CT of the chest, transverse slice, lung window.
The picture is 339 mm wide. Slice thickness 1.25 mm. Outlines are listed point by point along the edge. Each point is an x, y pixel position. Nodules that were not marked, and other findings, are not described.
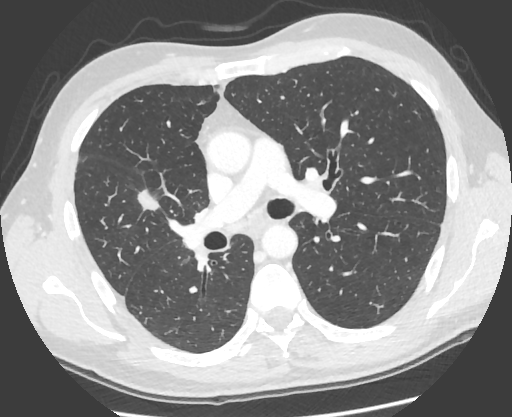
Description: Solid nodule in the right mid zone, about 15 by 7 mm. Outline: 140,194 140,200 143,202 147,209 156,209 157,205 144,191.